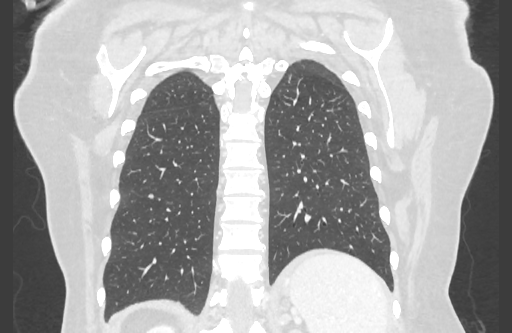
Chest CT, contrast-enhanced, coronal reformat, lung window.
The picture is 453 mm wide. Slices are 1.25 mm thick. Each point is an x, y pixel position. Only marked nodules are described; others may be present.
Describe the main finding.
Nodule in the right lung, about 6 mm.
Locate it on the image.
It lies at (151, 196).